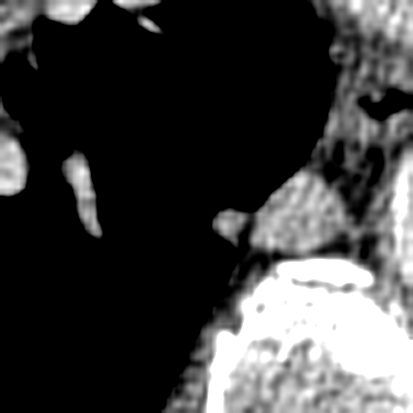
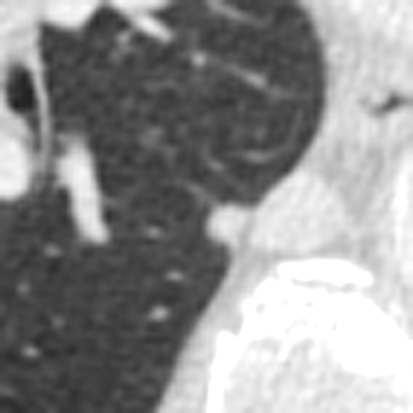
CT of the lungs, magnified transverse slice, shown in a soft-tissue window and a lung window.
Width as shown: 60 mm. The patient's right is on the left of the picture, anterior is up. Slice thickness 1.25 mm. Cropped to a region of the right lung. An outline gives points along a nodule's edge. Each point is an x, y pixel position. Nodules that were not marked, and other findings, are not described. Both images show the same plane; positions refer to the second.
Lung nodule in the right lung, about 0.6 x 0.6 cm. Outline: 224,210 211,222 210,235 225,249 239,249 243,213.